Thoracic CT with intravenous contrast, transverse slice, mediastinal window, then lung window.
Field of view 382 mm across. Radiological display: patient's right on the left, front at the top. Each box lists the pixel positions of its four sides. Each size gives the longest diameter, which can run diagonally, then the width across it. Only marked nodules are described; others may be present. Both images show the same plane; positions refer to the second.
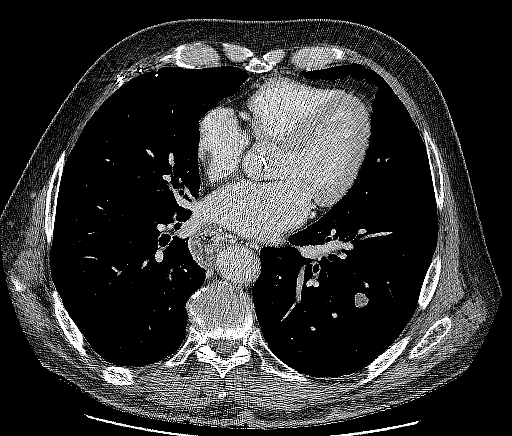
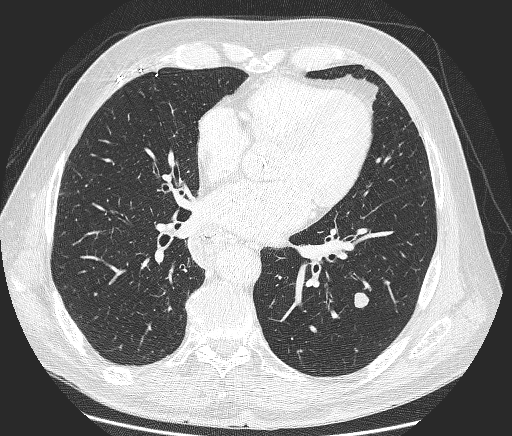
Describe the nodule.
There is a round solid nodule in the left lung, posterior, away from the chest wall, measuring about 13 by 13 mm.
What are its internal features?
It is of uniform soft-tissue density and hides the vessels within it.
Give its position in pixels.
Its bounding box is left=354, top=293, right=369, bottom=308.